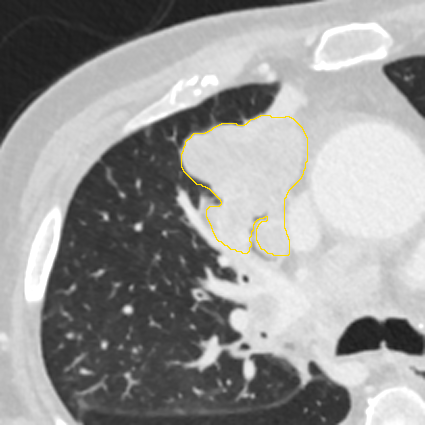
Thoracic CT, magnified axial image, lung window settings.
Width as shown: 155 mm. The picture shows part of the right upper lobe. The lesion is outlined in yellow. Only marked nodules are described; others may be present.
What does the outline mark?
A solid lung mass is seen in the right upper lobe; it measures about 55 by 49 mm on this slice.